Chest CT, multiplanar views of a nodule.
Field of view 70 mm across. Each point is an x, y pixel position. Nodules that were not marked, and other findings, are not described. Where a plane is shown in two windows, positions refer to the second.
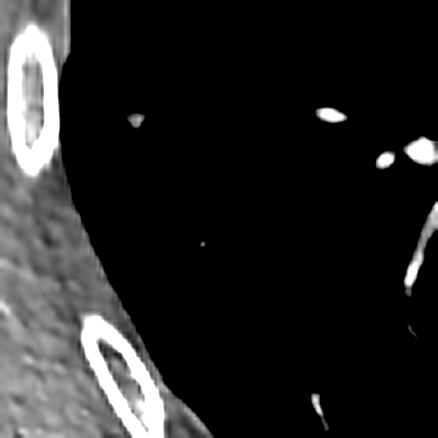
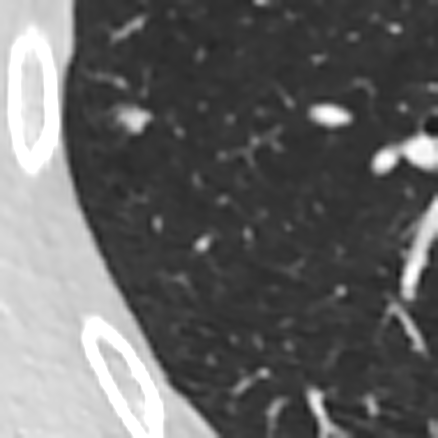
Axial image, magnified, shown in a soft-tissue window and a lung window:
A nodule is seen in the lung, subpleural; it measures about 6 by 4 mm on this slice. Distance to the pleura is about 8 mm. It lies at (136, 122).
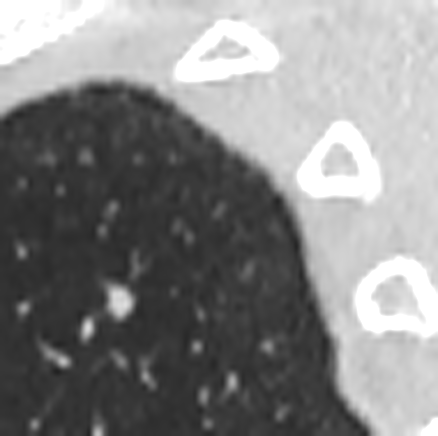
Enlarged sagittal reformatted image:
A nodule is seen in the lung; it measures about 5 mm on this plane. Location on the image: (122, 300).
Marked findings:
Nodule in the lung. It is 6 by 4 mm at its widest and spans 5 mm craniocaudally.